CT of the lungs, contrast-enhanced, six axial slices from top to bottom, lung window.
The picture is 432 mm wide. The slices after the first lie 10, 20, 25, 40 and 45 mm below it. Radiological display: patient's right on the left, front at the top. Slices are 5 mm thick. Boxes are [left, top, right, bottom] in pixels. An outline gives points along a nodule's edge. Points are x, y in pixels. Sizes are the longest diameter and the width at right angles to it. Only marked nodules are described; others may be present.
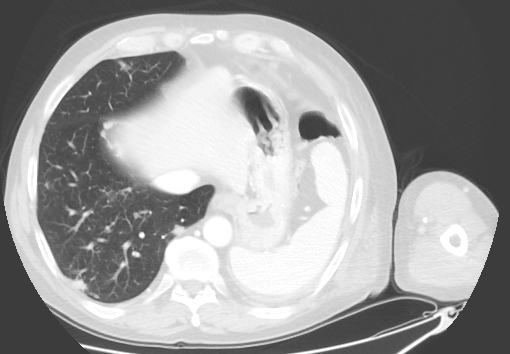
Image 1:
This slice shows at least two nodules. (1) Irregular nodule or cluster of touching nodules, 1.5 x 0.8 cm, in the right lung, posterior, outline 74,281 75,285 80,290 82,288 88,290 87,286 82,282 82,280. (2) Nodule, 1.0 x 0.9 cm, posteriorly, within [173, 225, 184, 235].
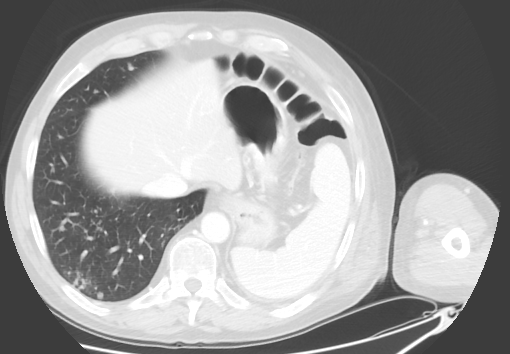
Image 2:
There are two pulmonary nodules on this slice. (1) Nodule, 0.7 x 0.5 cm, in the right lung, posterior, against the costal pleura, at (100, 295). (2) 0.7 x 0.5 cm nodule, anterior, close to the pleura, at (131, 68).
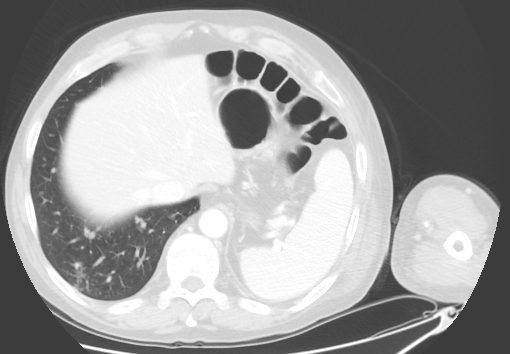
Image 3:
Four nodules are seen on this slice. (1) 0.5 x 0.4 cm nodule in the right lung, at (54, 169). (2) Nodule, 1.2 x 0.9 cm, in the right lung, posteriorly, within [86, 228, 95, 239]. (3) Nodule, 0.6 x 0.4 cm, posterior, at (137, 221). (4) Nodule, 0.5 x 0.5 cm, posteriorly, at (144, 225).
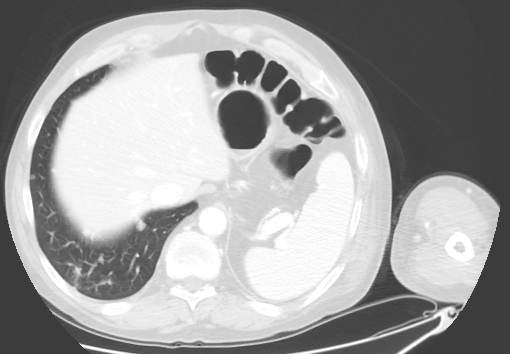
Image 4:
This slice shows four pulmonary nodules. (1) Nodule, 0.5 x 0.4 cm, in the right lung, at (33, 177). (2) Nodule, 0.4 x 0.3 cm, in the right lung, anterior, peripheral, at (48, 134). (3) 0.7 x 0.5 cm nodule in the right lung, posteriorly, at (78, 270). (4) Nodule, 0.9 x 0.8 cm, posteriorly, within [137, 221, 146, 231].
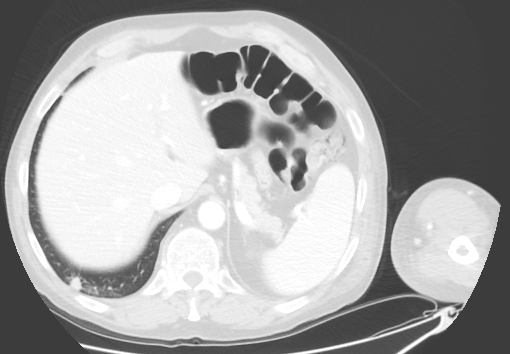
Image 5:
There is a solid nodule in the right lung, posteriorly, against the costal pleura, measuring about 1.2 x 0.9 cm. It is of uniform soft-tissue density and hides the vessels within it. Location on the image: [71, 277, 81, 290].
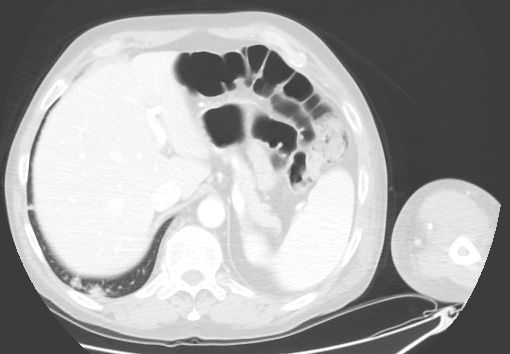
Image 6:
Two nodules are seen on this slice. (1) Solid nodule, 1.2 x 0.8 cm, in the right lung, posterior, in contact with the chest wall pleura, within [71, 278, 82, 289]. (2) 1.7 x 0.9 cm solid nodule in the right lung, against the costal pleura, outline 87,292 97,296 104,296 106,294 98,286 92,287.
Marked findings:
Multiple pulmonary nodules.